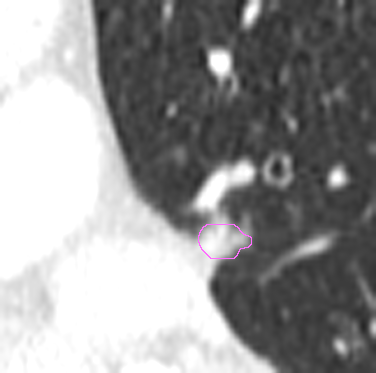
Chest CT, coronal reformat, magnified, lung window (level -550, width 1400 HU).
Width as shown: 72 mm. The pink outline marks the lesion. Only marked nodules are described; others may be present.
There is an oval solid lesion in the lung, measuring about 10 x 6 mm.